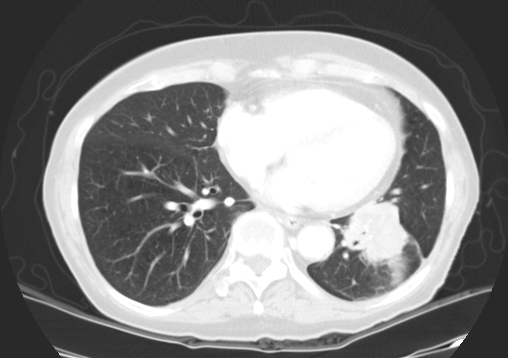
Thoracic CT, an overview slice, then enlarged views.
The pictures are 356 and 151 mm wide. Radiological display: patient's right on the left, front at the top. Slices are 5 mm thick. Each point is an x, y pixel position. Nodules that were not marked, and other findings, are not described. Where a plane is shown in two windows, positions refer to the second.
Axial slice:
Solid mass in the left lower lobe, about 47 by 43 mm. Position: (375, 228).
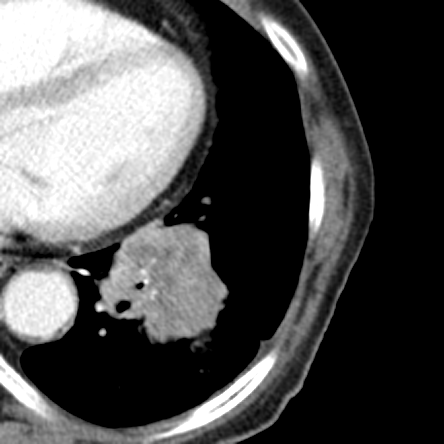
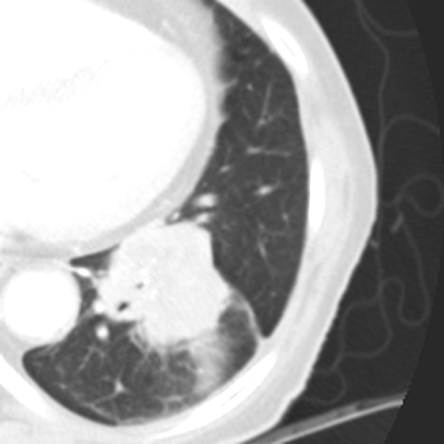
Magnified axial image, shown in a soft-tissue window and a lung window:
There is a solid mass in the lung, measuring about 47 by 43 mm. It is of uniform soft-tissue density and hides the vessels within it. On the soft-tissue window it remains visible, about 70 HU.
IMPRESSION: Solid mass in the left lower lobe, up to 47 mm on these images.